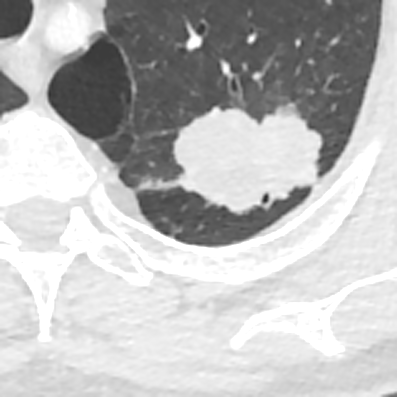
CT of the lungs, axial image, magnified, lung window (level -600, width 1600 HU).
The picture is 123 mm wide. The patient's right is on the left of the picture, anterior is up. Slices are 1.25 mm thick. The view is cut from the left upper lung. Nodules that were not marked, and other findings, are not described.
A solid lung mass is seen in the left upper lung, subpleural; it measures about 4.6 x 3.2 cm on this slice. It is dense throughout, with no ground-glass part.